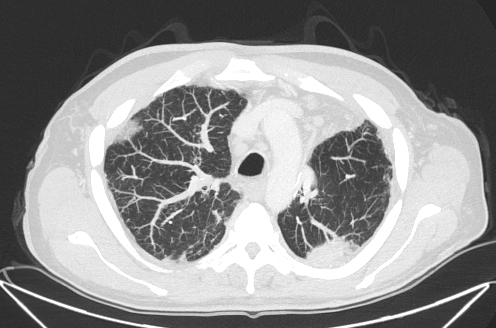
CT of the chest, axial MIP over 11 mm, lung window settings.
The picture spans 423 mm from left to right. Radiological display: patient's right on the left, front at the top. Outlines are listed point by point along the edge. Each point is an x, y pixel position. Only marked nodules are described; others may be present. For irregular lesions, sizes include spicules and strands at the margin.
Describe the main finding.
A lung nodule is seen in the right upper lobe, anterior; it measures about 34 x 20 mm on this projection.
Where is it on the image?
Its outline runs through 135,115 133,120 129,119 122,123 121,119 109,144 118,142 121,144 131,140 136,133 144,128 139,124.